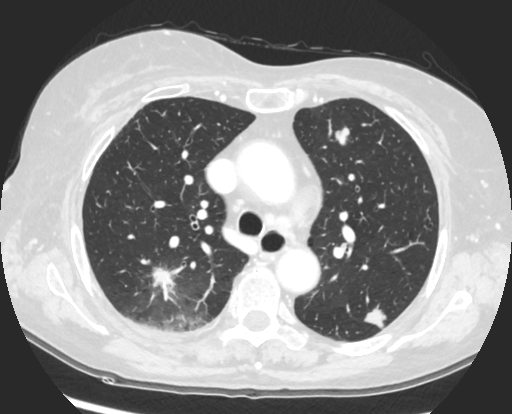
CT of the chest, transverse slice, lung window (level -550, width 1400 HU).
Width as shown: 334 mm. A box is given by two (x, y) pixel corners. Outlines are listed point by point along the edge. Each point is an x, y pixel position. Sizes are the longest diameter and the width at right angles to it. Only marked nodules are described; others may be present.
Findings: There are three pulmonary nodules on this slice. (1) 1.6 x 1.1 cm solid nodule in the right lung, posterior, outline (155, 268) (152, 275) (160, 285) (173, 284) (171, 280) (171, 275) (168, 271) (163, 271). (2) 1.1 x 0.8 cm solid nodule in the left upper zone, anterior, surrounded by aerated lung, within (337, 128)-(349, 144). (3) Solid nodule, 1.5 x 1.4 cm, in the upper zone of the left lung, posterior, against the costal pleura, outline (377, 307) (368, 313) (365, 321) (382, 327) (384, 326) (383, 322) (387, 319) (387, 317) (381, 309).
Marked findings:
Three pulmonary nodules in both lungs, the largest 1.6 cm on this slice.